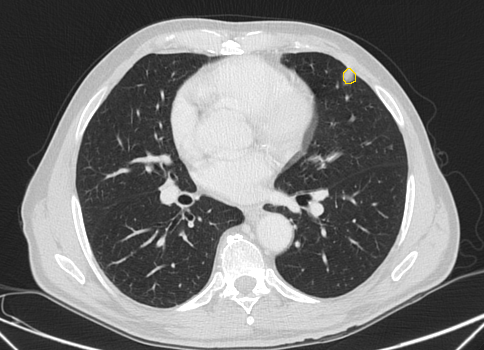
CT of the lungs, contrast-enhanced, axial image, lung window.
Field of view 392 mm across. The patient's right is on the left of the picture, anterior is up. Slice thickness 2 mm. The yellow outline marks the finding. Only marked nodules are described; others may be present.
Description: A solid nodule is seen in the mid zone of the left lung, anteriorly; it measures about 1.1 x 1.0 cm on this slice.